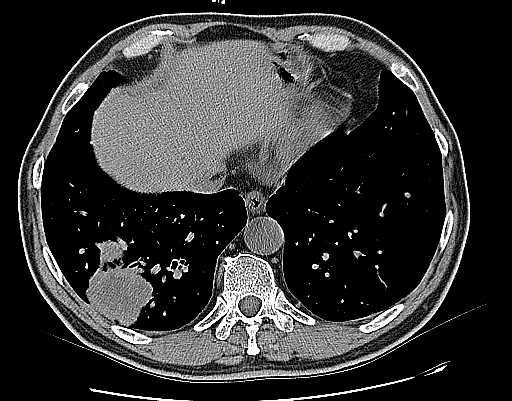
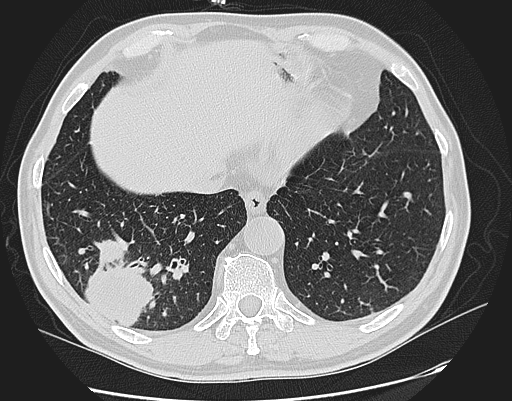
Thoracic CT, non-contrast, axial slice, shown in a soft-tissue window and a lung window.
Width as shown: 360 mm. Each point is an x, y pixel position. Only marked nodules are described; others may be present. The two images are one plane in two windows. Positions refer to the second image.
Findings: There is a solid mass in the right lower lobe, posterior, against the costal pleura, measuring about 66 x 48 mm. It is of soft-tissue attenuation, about 40 HU. Location on the image: (121, 293).
Summary: 66 mm solid mass in the right lower lobe.